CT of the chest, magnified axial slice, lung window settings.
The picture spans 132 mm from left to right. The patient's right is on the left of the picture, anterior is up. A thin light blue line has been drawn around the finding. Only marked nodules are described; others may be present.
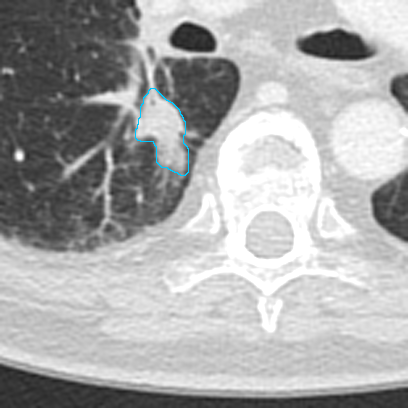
This slice shows a solid nodule of about 29 by 16 mm in the lung. It is dense throughout, with no ground-glass part.